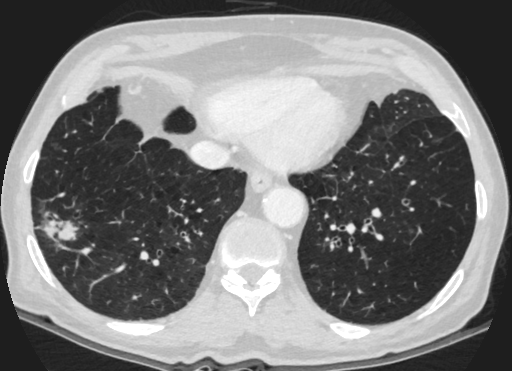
Chest CT with intravenous contrast, series of four axial images, cranial to caudal, lung window (level -450, width 1500 HU).
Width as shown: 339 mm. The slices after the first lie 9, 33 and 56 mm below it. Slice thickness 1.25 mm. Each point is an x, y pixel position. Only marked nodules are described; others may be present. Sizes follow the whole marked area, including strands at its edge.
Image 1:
There is a solid mass in the right lower lobe, measuring about 1.2 x 1.0 cm. It is larger on the slices above. It lies at (67, 232).
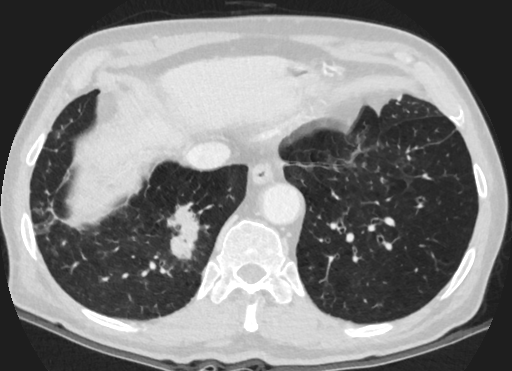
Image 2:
A solid mass is seen in the right lower lobe; it measures about 3.6 x 2.1 cm on this slice. It is larger on the slices below. It lies at (180, 245).
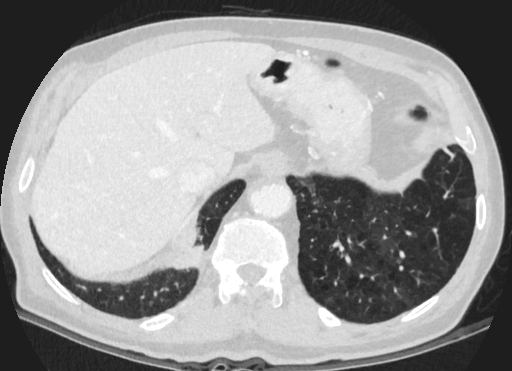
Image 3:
A solid mass is seen in the right lower lobe; it measures about 3.0 x 1.8 cm on this slice. It is larger on the slices above. Location on the image: (186, 257).
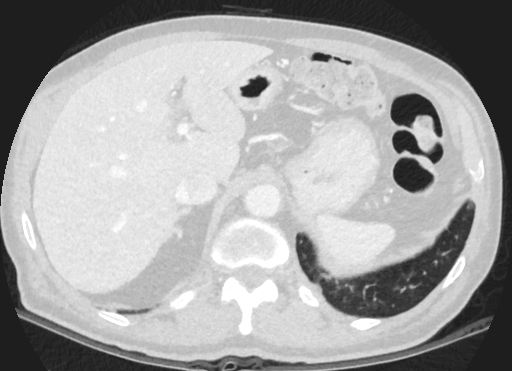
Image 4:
No nodule is recorded at this level.
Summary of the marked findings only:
Two lesions are seen on these slices in the right lung.